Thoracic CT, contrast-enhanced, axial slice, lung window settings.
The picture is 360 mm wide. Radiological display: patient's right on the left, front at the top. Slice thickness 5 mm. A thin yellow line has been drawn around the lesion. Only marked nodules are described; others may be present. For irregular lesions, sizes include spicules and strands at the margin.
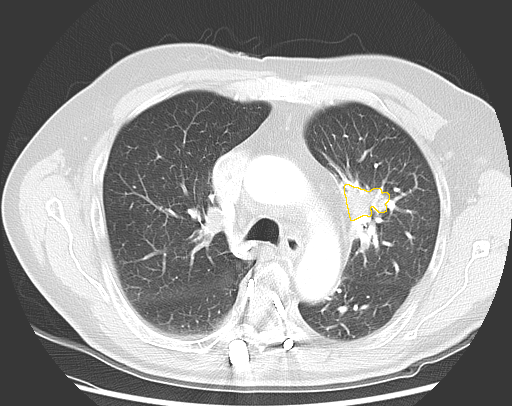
FINDINGS: A solid mass is seen in the left upper lobe; it measures about 3.3 x 2.9 cm on this slice.